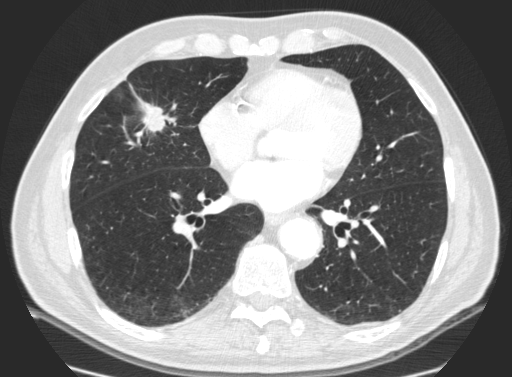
CT of the chest, an overview slice, then enlarged views.
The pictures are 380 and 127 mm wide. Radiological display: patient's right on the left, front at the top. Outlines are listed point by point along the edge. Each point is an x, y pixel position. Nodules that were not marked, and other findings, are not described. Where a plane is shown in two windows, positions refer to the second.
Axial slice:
A solid nodule is seen in the right lung, anterior, surrounded by aerated lung; it measures about 2.3 x 1.7 cm on this slice. Outline: 147,104 145,106 144,119 145,126 150,131 160,131 165,122 162,110 160,108.
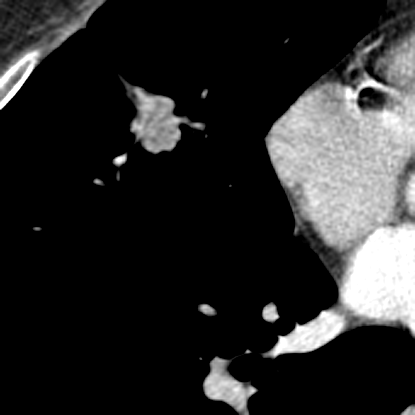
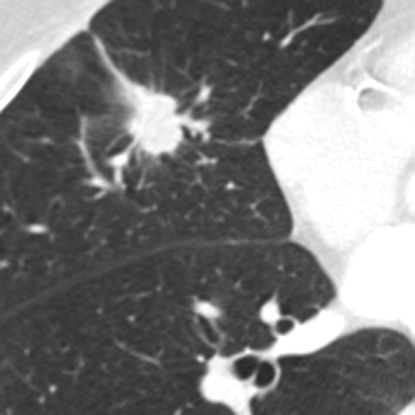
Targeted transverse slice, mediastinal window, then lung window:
About 2.3 x 1.7 cm here. It is of uniform soft-tissue density and hides the vessels within it. It is of soft-tissue attenuation, about 70 HU. Its outline runs through 140,87 133,95 131,134 134,142 146,154 171,154 183,132 176,103 170,97.
Impression: Solid nodule in the right lung, up to 2.3 cm on these images.